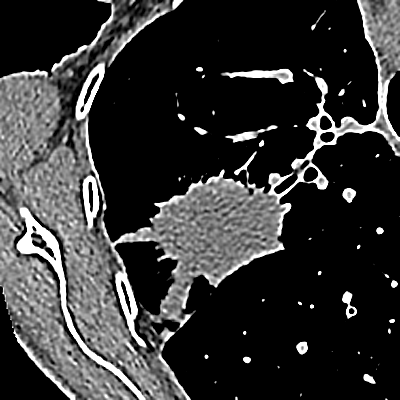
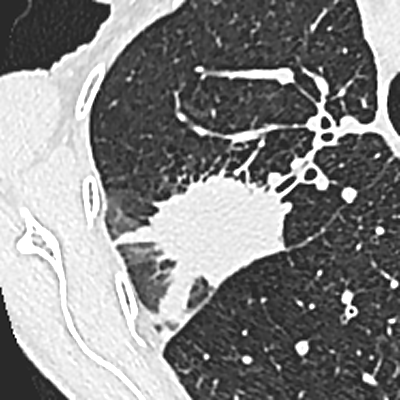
CT of the lungs, magnified axial slice, mediastinal window, then lung window.
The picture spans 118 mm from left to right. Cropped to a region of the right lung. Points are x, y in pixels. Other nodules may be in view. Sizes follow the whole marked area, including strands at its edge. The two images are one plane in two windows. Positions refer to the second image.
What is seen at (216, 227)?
Irregular mass or group of merging nodules in the right lung, about 57 by 40 mm. It is dense throughout, with no ground-glass part. It is of soft-tissue attenuation, about 40 HU.